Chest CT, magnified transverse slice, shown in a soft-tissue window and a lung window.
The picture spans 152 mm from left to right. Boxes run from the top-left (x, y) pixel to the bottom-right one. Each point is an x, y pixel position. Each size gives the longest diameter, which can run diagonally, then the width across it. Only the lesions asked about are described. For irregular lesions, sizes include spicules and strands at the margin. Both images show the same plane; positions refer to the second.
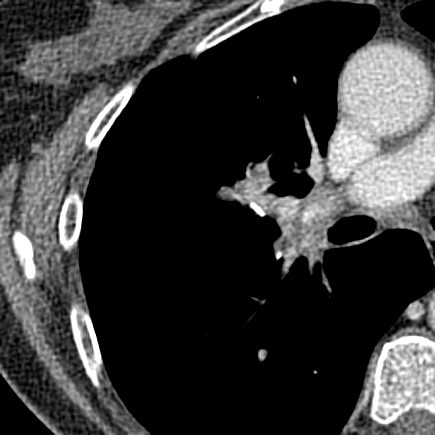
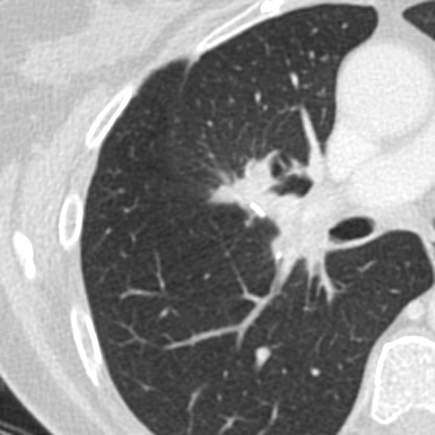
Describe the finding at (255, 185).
Solid nodule in the lung, against the mediastinum or hilum, about 3.0 x 2.4 cm. It is of uniform soft-tissue density and hides the vessels within it.
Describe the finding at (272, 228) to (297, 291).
Solid nodule in the lung, against the mediastinum or hilum, about 2.2 x 1.0 cm.